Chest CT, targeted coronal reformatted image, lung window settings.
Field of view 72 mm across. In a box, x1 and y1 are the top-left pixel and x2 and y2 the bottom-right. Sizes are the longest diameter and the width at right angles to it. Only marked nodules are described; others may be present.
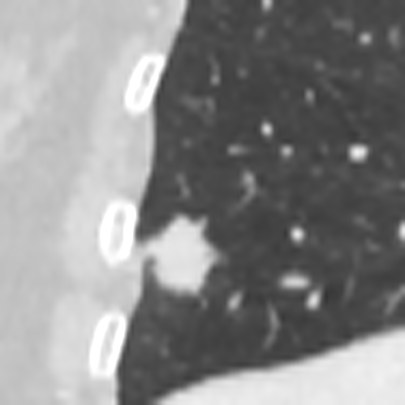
A solid nodule is seen in the lung; it measures about 14 x 12 mm on this plane. It is of uniform soft-tissue density and hides the vessels within it. Location on the image: x1=145 y1=216 x2=213 y2=292.